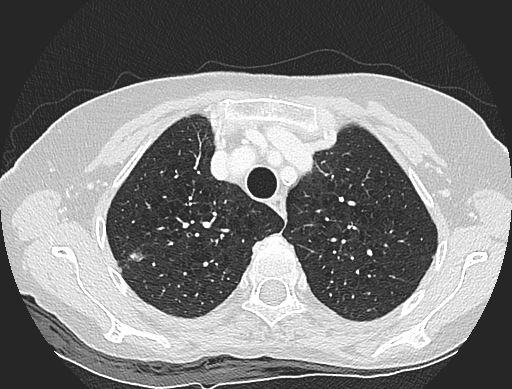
Thoracic CT, axial slice, lung window.
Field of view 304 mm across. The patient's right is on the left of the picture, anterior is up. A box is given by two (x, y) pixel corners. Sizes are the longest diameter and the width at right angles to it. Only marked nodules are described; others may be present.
{"findings": "Nodule in the right upper zone, about 7 by 5 mm.", "position": "It lies within (131, 253)-(143, 261)."}